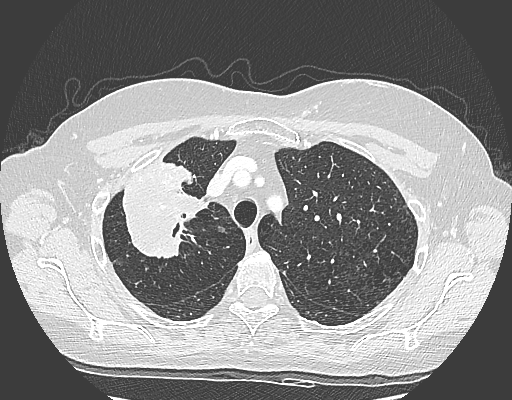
Thoracic CT, contrast-enhanced, axial slice, lung window.
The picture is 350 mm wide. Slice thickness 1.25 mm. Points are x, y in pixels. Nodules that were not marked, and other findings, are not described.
There is a solid mass in the right lung, measuring about 67 x 58 mm. Location on the image: (156, 208).